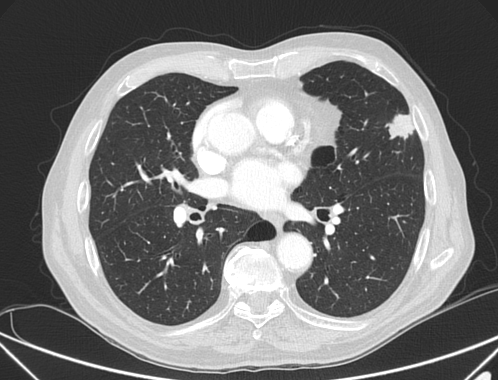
Chest CT with intravenous contrast, an overview slice, then enlarged views.
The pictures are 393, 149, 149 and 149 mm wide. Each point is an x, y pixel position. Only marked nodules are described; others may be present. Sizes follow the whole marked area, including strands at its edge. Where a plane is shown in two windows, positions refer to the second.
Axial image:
Irregular solid nodule in the left mid zone, anterior, abutting the pleura, about 24 by 18 mm. It lies at (402, 125).
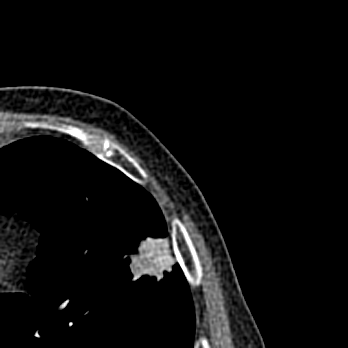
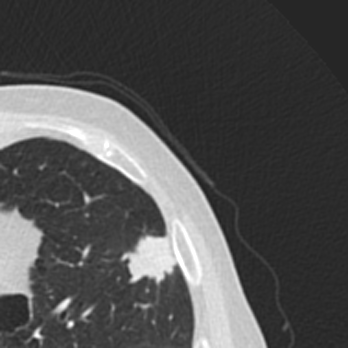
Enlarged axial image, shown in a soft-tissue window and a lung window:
A solid nodule is seen in the lung, in contact with the chest wall pleura; it measures about 24 by 18 mm on this slice. On the soft-tissue window it remains visible, about 70 HU.
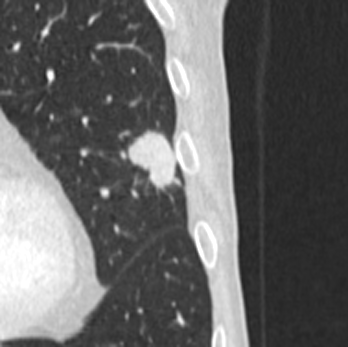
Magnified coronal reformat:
This plane shows a solid nodule of about 24 by 18 mm in the lung.
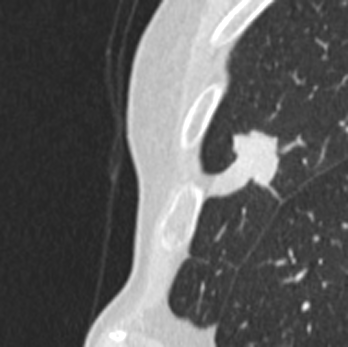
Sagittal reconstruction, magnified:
This plane shows an irregularly shaped solid nodule of about 37 by 24 mm in the lung.
Impression: Solid nodule in the mid zone of the left lung, up to 37 mm on these images.